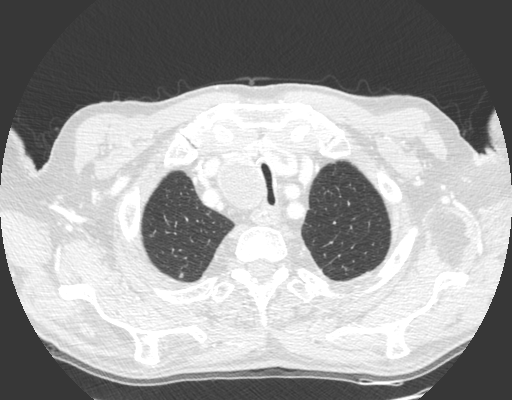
Chest CT, axial slice, lung window settings.
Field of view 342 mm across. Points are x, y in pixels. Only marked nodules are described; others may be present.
There is a nodule in the apical zone of the right lung, posterior, measuring about 4 mm. Location on the image: (181, 274).